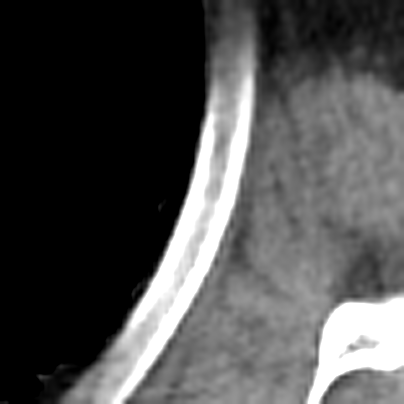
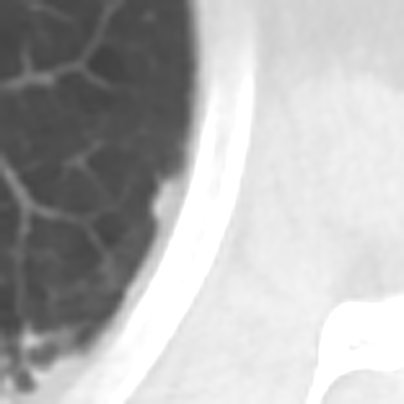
Thoracic CT, magnified axial image, mediastinal window, then lung window.
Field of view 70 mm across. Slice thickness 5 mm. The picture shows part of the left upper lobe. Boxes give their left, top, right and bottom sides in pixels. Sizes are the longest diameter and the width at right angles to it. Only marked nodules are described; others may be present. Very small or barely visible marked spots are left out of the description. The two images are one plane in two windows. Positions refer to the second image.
On this image: There is a solid pulmonary nodule in the left upper lobe, against the costal pleura, measuring about 0.7 x 0.3 cm. It is dense throughout, with no ground-glass part. Position: left=155, top=181, right=178, bottom=220.
Impression: Solid pulmonary nodule in the left upper lobe, 0.7 cm.